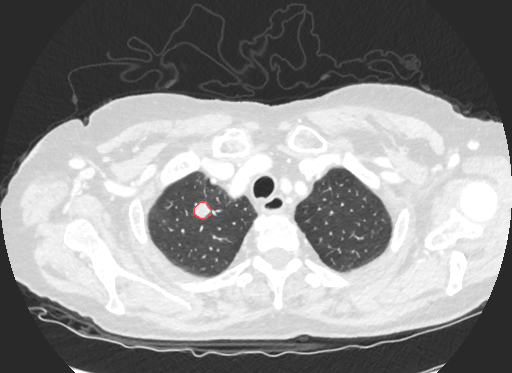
Thoracic CT with intravenous contrast, transverse slice, lung window (level -550, width 1400 HU).
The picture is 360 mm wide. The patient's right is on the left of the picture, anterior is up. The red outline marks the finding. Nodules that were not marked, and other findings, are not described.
On this image: Solid nodule in the right upper lobe, surrounded by aerated lung, about 11 by 11 mm.